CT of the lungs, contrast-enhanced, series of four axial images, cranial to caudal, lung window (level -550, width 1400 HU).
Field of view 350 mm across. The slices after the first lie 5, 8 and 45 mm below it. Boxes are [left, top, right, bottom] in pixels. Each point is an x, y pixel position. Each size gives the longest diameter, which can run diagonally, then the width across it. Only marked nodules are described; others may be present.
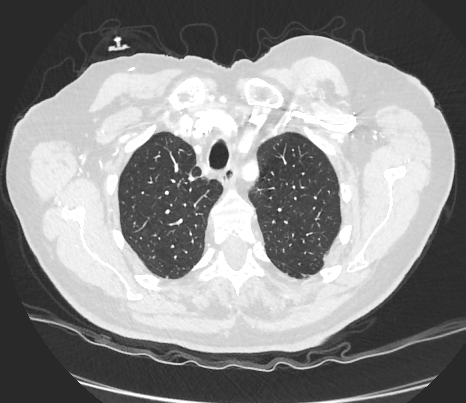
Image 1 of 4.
This slice shows a nodule of about 4 mm in the right upper lung, posteriorly, in contact with the chest wall pleura. Position: (167, 277).
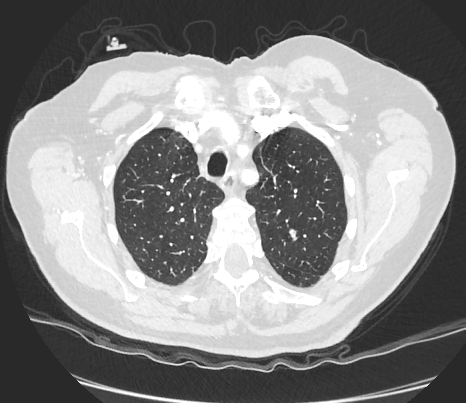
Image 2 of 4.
This slice shows a solid nodule of about 9 by 5 mm in the left upper lobe, surrounded by aerated lung. It is dense throughout, with no ground-glass part. It lies within [289, 230, 296, 240].
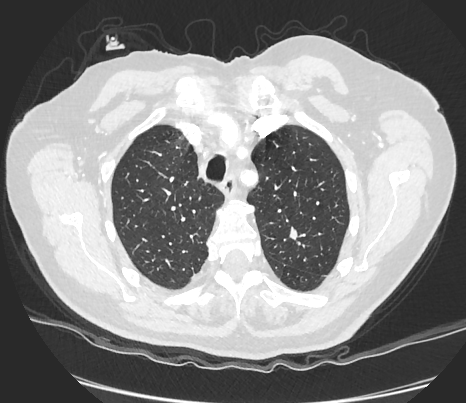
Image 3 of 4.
There is a solid nodule in the left upper lobe, surrounded by aerated lung, measuring about 10 by 6 mm. Location on the image: [290, 227, 297, 240].
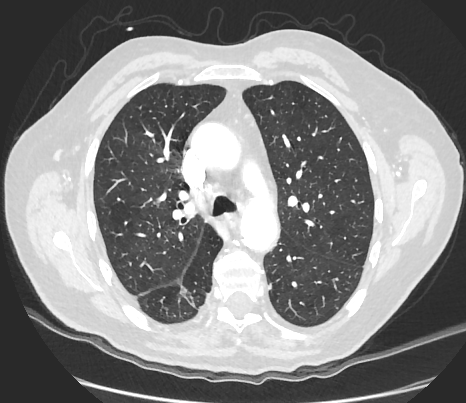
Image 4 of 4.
There are two pulmonary nodules on this slice. (1) Solid lesion, 7 by 5 mm, in the right lung, posteriorly, within [180, 286, 186, 296]. (2) Nodule, 6 by 3 mm, in the left lung, posteriorly, at (270, 286).
Summary: Multiple pulmonary nodules in both lungs.